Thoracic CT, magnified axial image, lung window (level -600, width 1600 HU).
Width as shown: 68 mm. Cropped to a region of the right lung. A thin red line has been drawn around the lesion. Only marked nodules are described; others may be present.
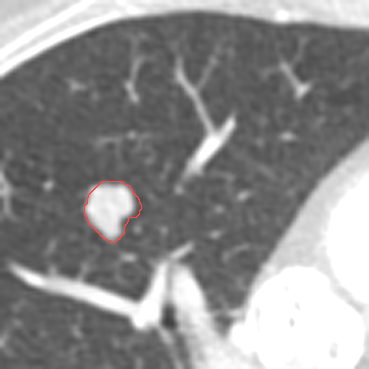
There is a solid pulmonary nodule in the right lung, surrounded by aerated lung, measuring about 1.1 x 1.0 cm. It is dense throughout, with no ground-glass part.